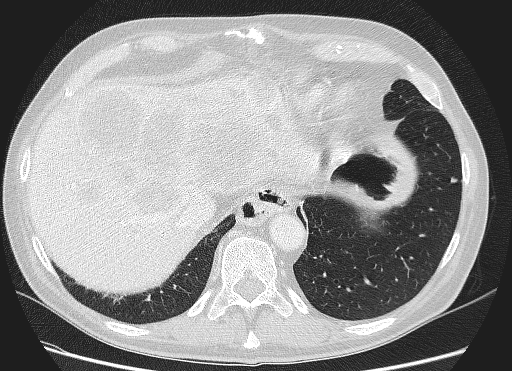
Thoracic CT, axial slice, lung window (level -450, width 1500 HU).
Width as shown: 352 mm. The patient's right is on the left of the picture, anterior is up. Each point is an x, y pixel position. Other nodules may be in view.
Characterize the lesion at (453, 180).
Nodule in the basal zone of the left lung, close to the pleura, about 0.6 x 0.5 cm. Distance to the pleura is about 2 mm.